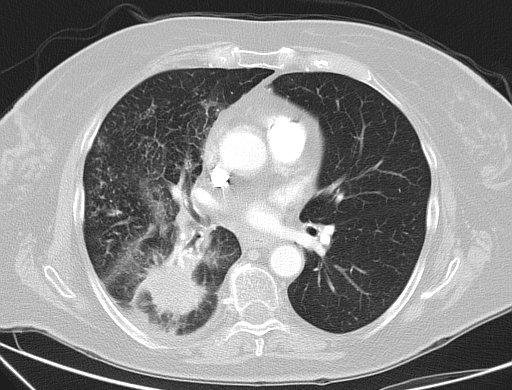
CT of the lungs, series of seven axial images, cranial to caudal, lung window.
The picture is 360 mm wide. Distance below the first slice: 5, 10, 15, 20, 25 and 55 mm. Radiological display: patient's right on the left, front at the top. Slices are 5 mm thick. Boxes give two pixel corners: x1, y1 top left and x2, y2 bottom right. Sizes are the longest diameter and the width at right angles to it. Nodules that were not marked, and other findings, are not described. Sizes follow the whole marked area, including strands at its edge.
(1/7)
This slice shows a solid lung mass of about 45 x 34 mm in the right lung, posterior. It lies within x1=146 y1=264 x2=207 y2=315.
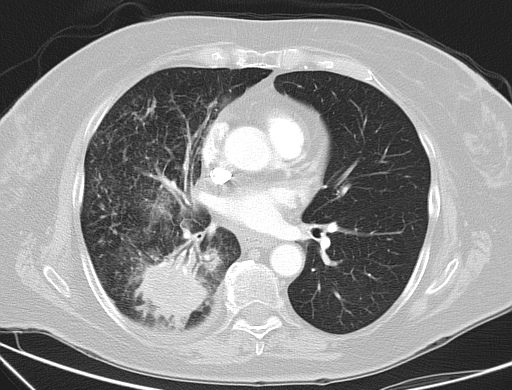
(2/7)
At this level it is about 47 x 42 mm. Position: x1=142 y1=264 x2=207 y2=326.
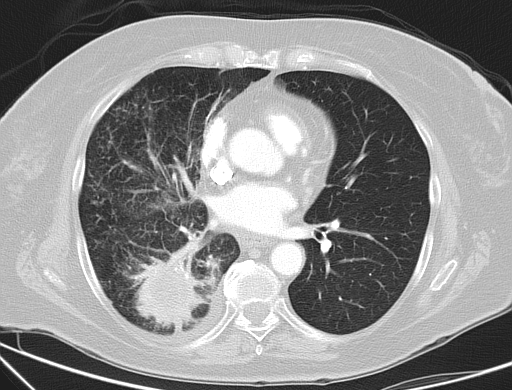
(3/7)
The lung mass measures about 52 x 47 mm here. It is largest on this slice. It is of uniform soft-tissue density and hides the vessels within it. Location on the image: x1=137 y1=259 x2=201 y2=329.
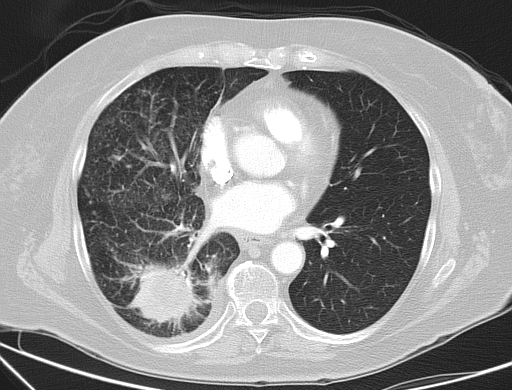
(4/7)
At this level it is about 47 x 42 mm. It lies within x1=127 y1=265 x2=192 y2=322.
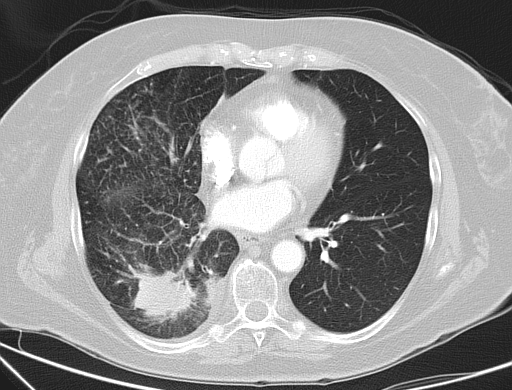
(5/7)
The lung mass measures about 42 x 31 mm here. Its bounding box is x1=135 y1=273 x2=193 y2=315.
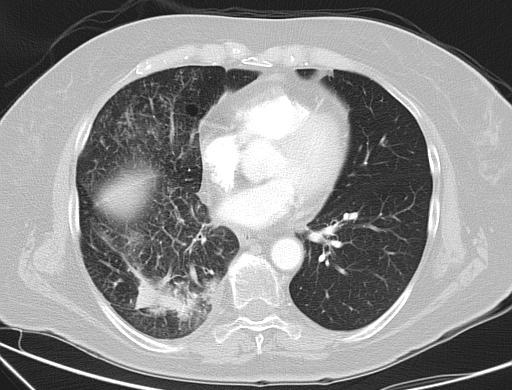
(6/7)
It measures about 41 x 19 mm on this slice. It lies within x1=139 y1=284 x2=194 y2=317.
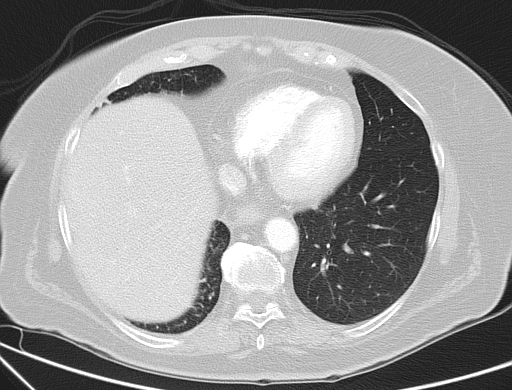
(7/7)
No nodule is marked on this slice.
Summary: Solid lung mass in the right lung, up to 52 mm on these images. A lung mass over 3 cm is treated as cancer until proven otherwise and usually needs PET/CT and tissue sampling.